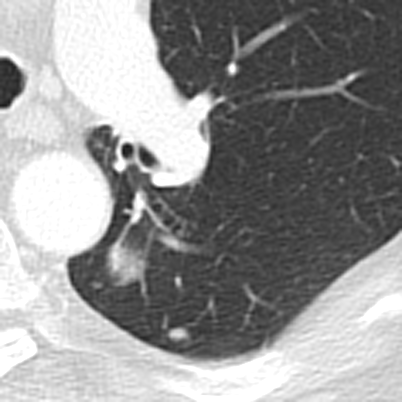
Chest CT, four magnified axial slices from top to bottom, lung window (level -550, width 1400 HU).
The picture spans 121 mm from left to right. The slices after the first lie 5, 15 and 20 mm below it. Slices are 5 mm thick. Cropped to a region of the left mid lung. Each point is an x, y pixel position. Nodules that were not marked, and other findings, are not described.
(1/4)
There are two pulmonary nodules on this slice. (1) Solid lung nodule, 13 by 9 mm, in the left mid lung, at (129, 262). (2) 6 by 3 mm lung nodule in the left lung, subpleural, at (178, 333).
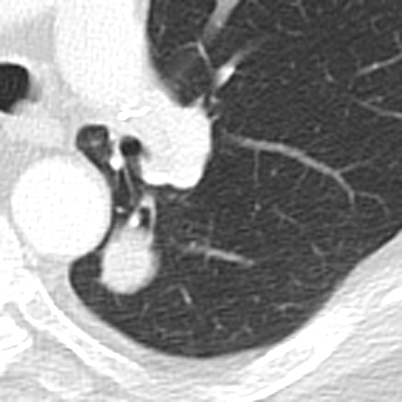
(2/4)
Solid lung nodule in the left mid zone, about 23 by 18 mm.
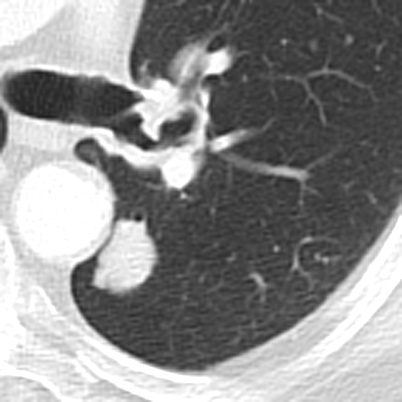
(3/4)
This slice shows a solid lung nodule of about 24 by 16 mm in the left mid zone.
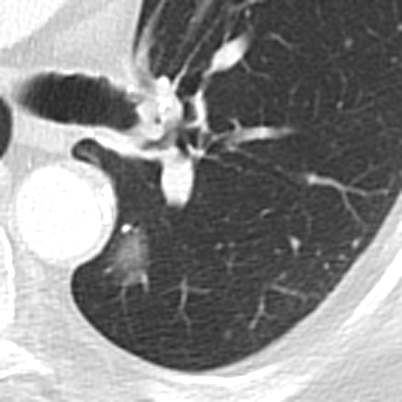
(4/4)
Solid lung nodule in the left mid zone, about 18 by 13 mm.
Conclusion: These slices show multiple nodules in the left lung.